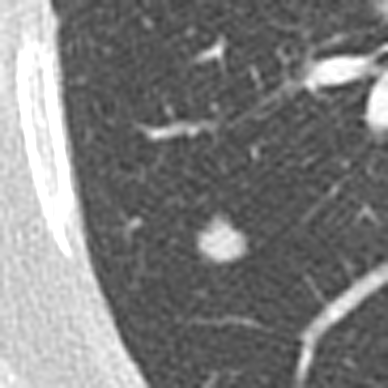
Thoracic CT, series of four magnified axial images, cranial to caudal, lung window settings.
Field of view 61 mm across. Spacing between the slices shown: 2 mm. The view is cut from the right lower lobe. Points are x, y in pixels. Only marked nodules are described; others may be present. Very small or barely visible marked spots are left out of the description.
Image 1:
Solid pulmonary nodule in the right lower lobe, about 0.9 x 0.9 cm. Location on the image: (222, 243).
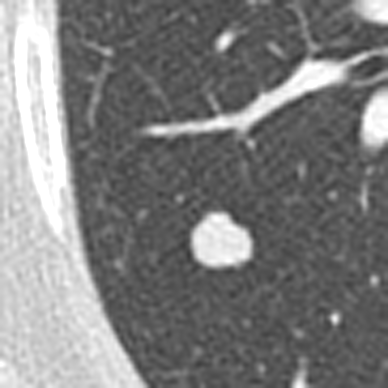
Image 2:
A rounded solid pulmonary nodule is seen in the right lower lobe, away from the chest wall; it measures about 1.1 x 1.1 cm on this slice.
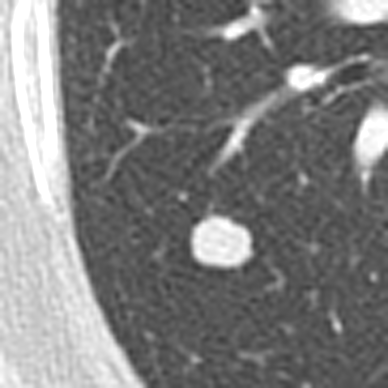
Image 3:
Rounded solid pulmonary nodule in the right lower lobe, away from the chest wall, about 1.0 x 0.9 cm. It is of uniform soft-tissue density and hides the vessels within it.
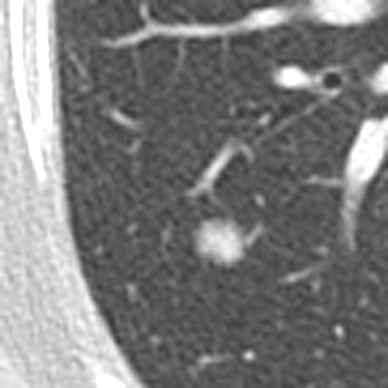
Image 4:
This slice shows a solid pulmonary nodule of about 0.9 x 0.9 cm in the right lower lobe. It lies at (222, 246).
Impression: Solid pulmonary nodule in the right lower lobe. It has a volume of about 550 mm³ and a craniocaudal extent of 9 mm.